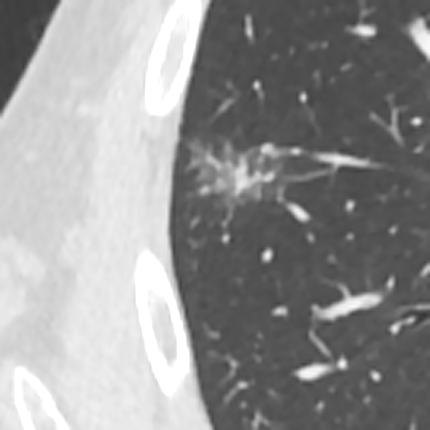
Chest CT, axial image, magnified, lung window.
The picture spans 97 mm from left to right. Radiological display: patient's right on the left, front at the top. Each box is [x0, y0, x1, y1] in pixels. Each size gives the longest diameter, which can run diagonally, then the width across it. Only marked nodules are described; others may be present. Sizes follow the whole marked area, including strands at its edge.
FINDINGS: This slice shows an irregular nodule or cluster of touching nodules of about 20 x 14 mm in the lung, peripheral. It has both a ground-glass part and a denser solid part. Location on the image: [191, 143, 273, 196].